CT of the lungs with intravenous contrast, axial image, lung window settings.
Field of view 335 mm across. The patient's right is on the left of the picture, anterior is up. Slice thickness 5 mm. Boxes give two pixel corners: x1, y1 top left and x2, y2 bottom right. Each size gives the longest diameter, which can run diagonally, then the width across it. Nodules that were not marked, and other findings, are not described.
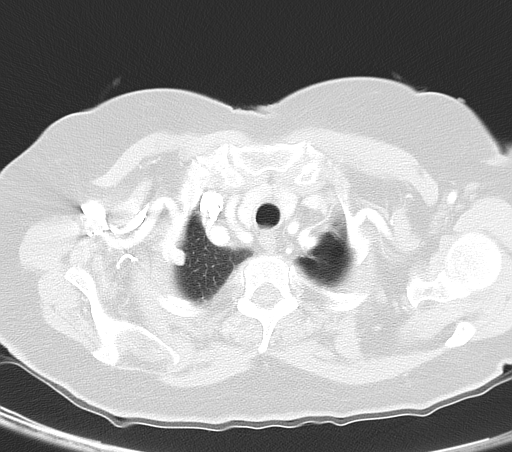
Solid nodule in the right upper lobe, subpleural, about 13 by 8 mm. It is of uniform soft-tissue density and hides the vessels within it. Position: x1=174 y1=248 x2=185 y2=267.